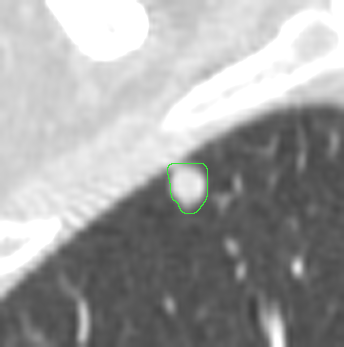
Chest CT, targeted coronal reformatted image, lung window settings.
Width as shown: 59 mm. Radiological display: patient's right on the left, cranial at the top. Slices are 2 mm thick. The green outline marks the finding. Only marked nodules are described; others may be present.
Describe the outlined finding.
This plane shows a solid nodule of about 9 x 7 mm in the lung.